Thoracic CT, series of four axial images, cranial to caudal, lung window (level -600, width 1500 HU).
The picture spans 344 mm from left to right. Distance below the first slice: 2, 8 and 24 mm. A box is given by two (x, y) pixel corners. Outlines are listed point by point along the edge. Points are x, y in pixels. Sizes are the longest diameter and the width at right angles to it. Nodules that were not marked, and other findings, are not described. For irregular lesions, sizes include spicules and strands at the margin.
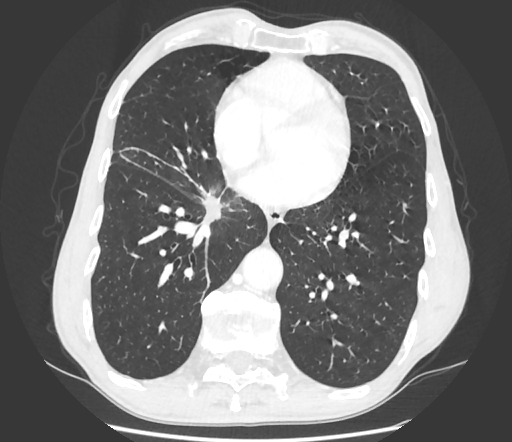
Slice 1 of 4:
Irregular solid nodule in the right lower zone, about 22 by 14 mm. It is of uniform soft-tissue density and hides the vessels within it. Its bounding box is (203, 193)-(222, 225).
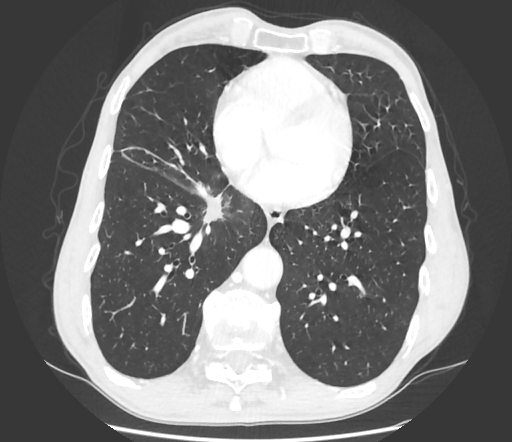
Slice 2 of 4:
About 20 by 16 mm here. Position: (204, 197)-(223, 222).
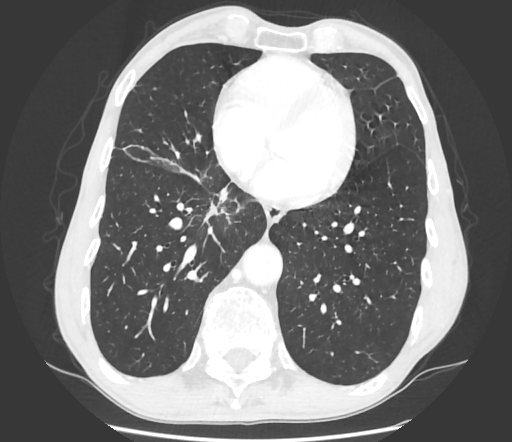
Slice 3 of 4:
At this level it is about 12 by 4 mm. Its outline runs through (213, 206) (208, 212) (205, 221) (207, 216) (212, 215) (215, 212) (215, 208).
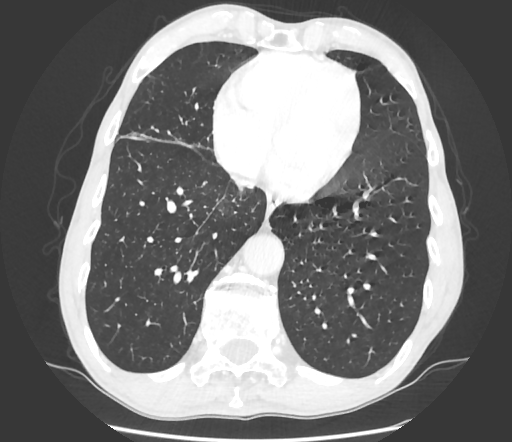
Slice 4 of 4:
No nodule is marked on this slice.
IMPRESSION: Solid nodule in the right lower zone, up to 22 mm on these images.